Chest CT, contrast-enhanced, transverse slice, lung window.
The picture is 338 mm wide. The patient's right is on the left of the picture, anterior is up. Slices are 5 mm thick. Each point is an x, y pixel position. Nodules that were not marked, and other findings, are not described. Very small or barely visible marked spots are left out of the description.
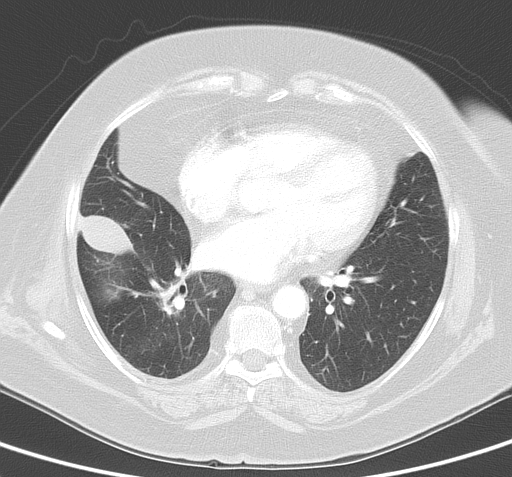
On this image: A solid lesion is seen in the right lung; it measures about 44 by 23 mm on this slice. It is of uniform soft-tissue density and hides the vessels within it. Position: (103, 233).
IMPRESSION: 44 mm solid lesion in the right lung.